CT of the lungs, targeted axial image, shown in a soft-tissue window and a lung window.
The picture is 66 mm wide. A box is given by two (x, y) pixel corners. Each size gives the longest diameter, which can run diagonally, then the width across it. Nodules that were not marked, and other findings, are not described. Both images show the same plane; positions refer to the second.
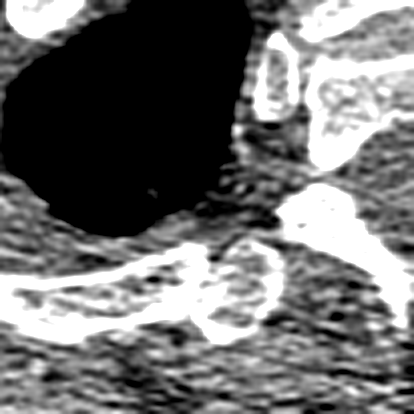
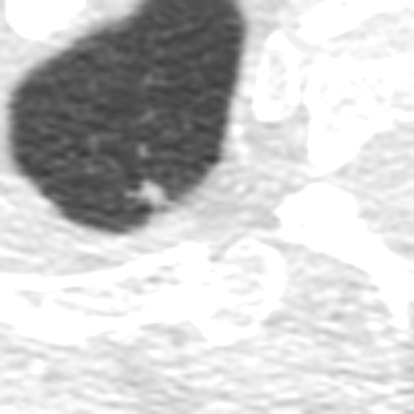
Description: There is a nodule in the lung, measuring about 4 mm. Position: (145, 183)-(164, 207).
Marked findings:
4 mm nodule in the lung.